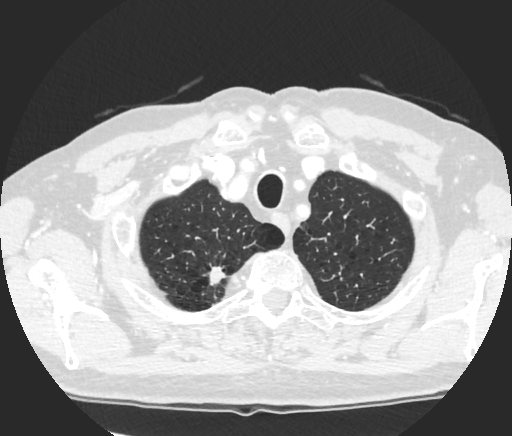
Thoracic CT, axial slice, lung window settings.
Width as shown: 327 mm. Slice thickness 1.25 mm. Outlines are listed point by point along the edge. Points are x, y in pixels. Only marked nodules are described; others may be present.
Description: Solid lung nodule in the apical zone of the right lung, posterior, about 13 x 10 mm. Outline: (220, 267) (213, 267) (210, 273) (210, 280) (212, 285) (219, 282) (222, 278) (225, 277).